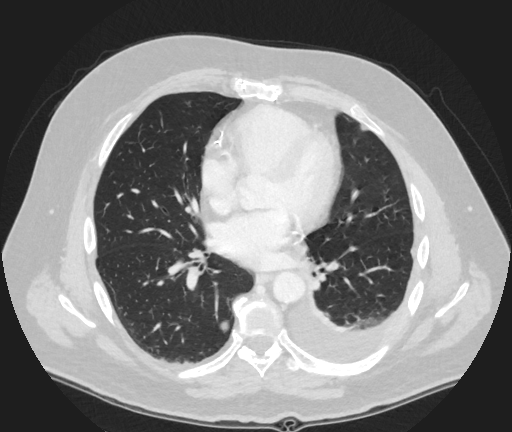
Thoracic CT, contrast-enhanced, transverse slice, lung window.
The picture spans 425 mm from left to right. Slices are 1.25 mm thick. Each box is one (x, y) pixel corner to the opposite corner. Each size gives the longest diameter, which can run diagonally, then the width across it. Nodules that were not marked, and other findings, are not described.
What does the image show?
This slice shows a solid nodule of about 12 by 8 mm in the right lung, posteriorly. This slice passes near its upper edge.
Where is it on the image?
Location on the image: (220, 320) to (229, 334).